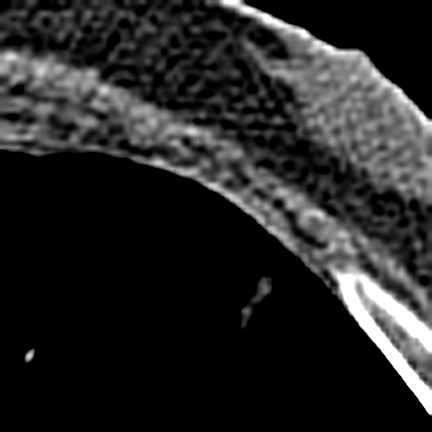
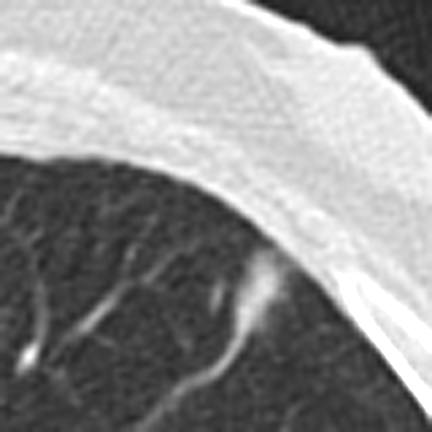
Thoracic CT, several views of one nodule.
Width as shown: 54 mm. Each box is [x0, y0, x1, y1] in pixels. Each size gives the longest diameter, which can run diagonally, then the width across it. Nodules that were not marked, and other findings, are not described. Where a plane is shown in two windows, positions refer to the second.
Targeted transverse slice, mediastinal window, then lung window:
This slice shows a solid nodule of about 12 by 5 mm in the lung. It lies within [238, 249, 280, 339].
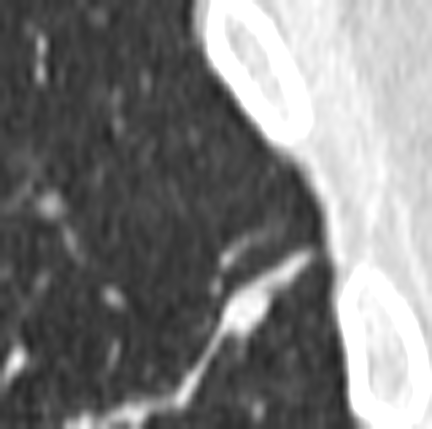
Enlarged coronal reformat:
This plane shows a solid nodule of about 10 by 5 mm in the lung. It lies within [232, 271, 290, 341].
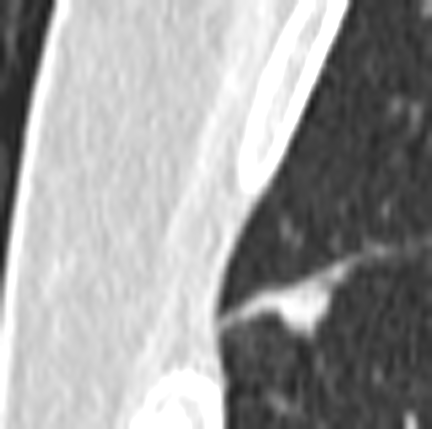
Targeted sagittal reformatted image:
There is a round solid nodule in the lung, measuring about 8 mm. Position: [275, 286, 334, 341].
Summary: Solid nodule in the lung. It has a volume of about 190 mm³ and a craniocaudal extent of 9 mm.